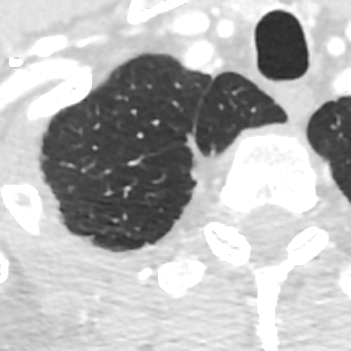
Chest CT, series of five enlarged axial images, cranial to caudal, lung window settings.
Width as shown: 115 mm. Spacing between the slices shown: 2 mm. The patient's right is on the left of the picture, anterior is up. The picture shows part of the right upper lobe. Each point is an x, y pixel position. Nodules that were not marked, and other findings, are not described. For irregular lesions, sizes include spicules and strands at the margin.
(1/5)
There is a lesion in the right upper lobe, measuring about 2.1 x 0.9 cm.
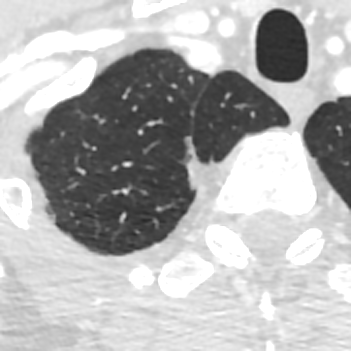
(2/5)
A lesion is seen in the right upper lobe; it measures about 1.7 x 1.2 cm on this slice.
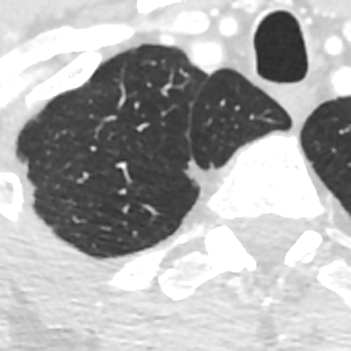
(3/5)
There is a lesion in the right upper lobe, measuring about 1.3 x 1.2 cm.
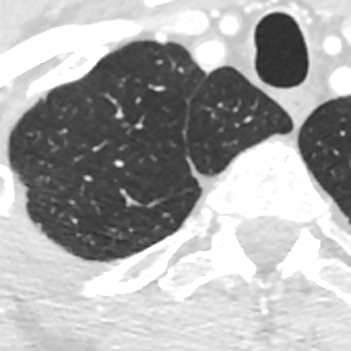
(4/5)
A lesion is seen in the right upper lobe; it measures about 0.7 x 0.5 cm on this slice. It is larger on the slices above. It lies at (204, 181).
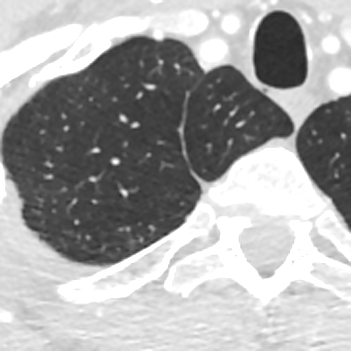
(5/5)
There is a lesion in the right upper lobe, measuring about 0.6 x 0.4 cm. It is larger on the slices above. It lies at (204, 185).
Summary: Lesion in the right upper lobe, up to 2.1 cm on these images.